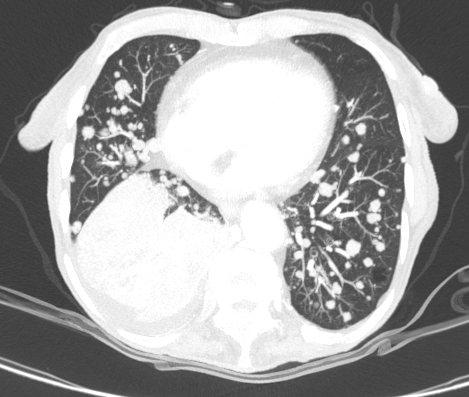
CT of the lungs, axial MIP over 9 mm, lung window settings.
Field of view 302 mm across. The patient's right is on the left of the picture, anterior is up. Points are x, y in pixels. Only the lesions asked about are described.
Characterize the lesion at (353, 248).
Solid nodule in the left lower lobe, posterior, about 12 by 11 mm.